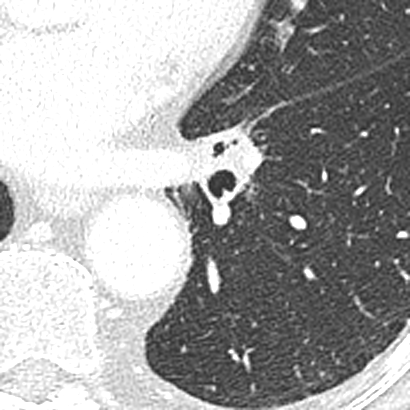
CT of the chest, series of six magnified axial images, cranial to caudal, lung window settings.
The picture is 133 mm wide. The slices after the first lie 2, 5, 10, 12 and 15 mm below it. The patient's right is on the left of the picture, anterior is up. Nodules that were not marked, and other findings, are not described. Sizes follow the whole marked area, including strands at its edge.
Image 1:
Solid mass in the lung, about 2.2 x 1.9 cm.
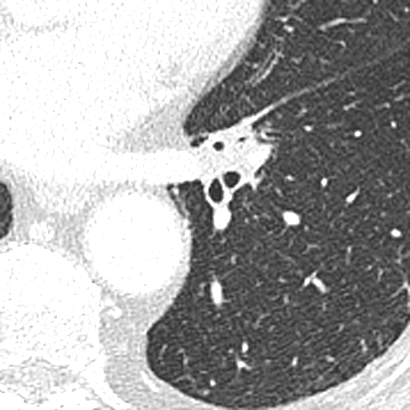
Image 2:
This slice shows a solid mass of about 2.4 x 1.8 cm in the lung.
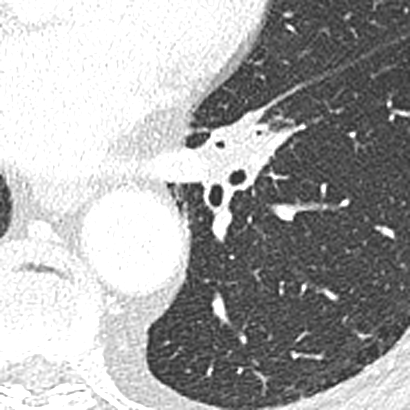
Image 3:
This slice shows a solid mass of about 2.7 x 2.1 cm in the lung. It is of uniform soft-tissue density and hides the vessels within it.
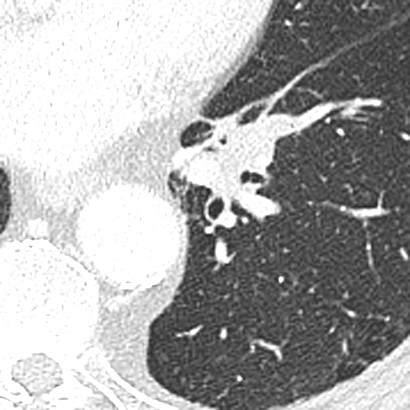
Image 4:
A lobulated or irregular solid mass is seen in the lung; it measures about 3.2 x 1.6 cm on this slice.
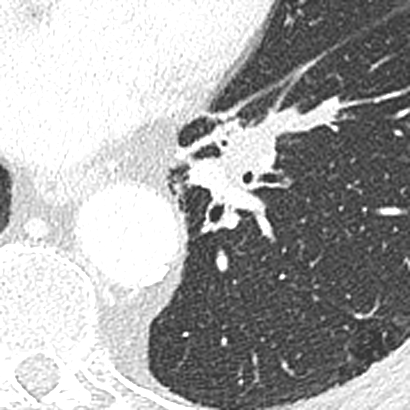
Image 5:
Solid mass in the lung, about 3.0 x 1.5 cm.
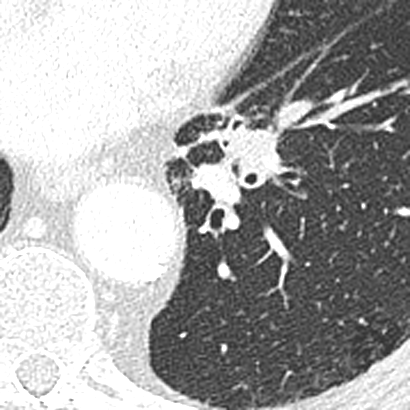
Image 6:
A solid mass is seen in the lung; it measures about 1.4 x 1.4 cm on this slice.
IMPRESSION: Solid mass in the lung, up to 3.2 cm on these images.